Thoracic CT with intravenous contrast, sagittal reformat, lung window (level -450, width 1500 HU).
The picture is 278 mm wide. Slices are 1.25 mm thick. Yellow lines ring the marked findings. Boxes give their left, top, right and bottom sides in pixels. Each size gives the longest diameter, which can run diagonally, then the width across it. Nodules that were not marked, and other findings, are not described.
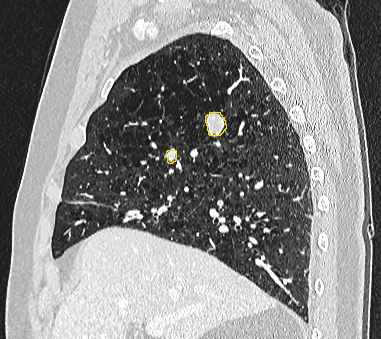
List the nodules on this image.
This plane shows two pulmonary nodules. (1) Solid nodule, 10 by 8 mm, in the mid lung, within left=167, top=151, right=175, bottom=162. (2) 17 by 16 mm solid nodule in the upper lobe, within left=206, top=113, right=225, bottom=134.